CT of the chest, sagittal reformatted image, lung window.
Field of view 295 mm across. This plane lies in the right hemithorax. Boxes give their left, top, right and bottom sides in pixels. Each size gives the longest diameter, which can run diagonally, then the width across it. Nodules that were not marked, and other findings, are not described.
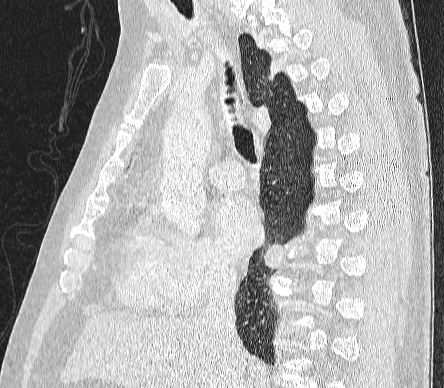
There is a solid nodule in the right lower zone, measuring about 1.8 x 1.3 cm. It is dense throughout, with no ground-glass part. It lies within left=265, top=245, right=282, bottom=268.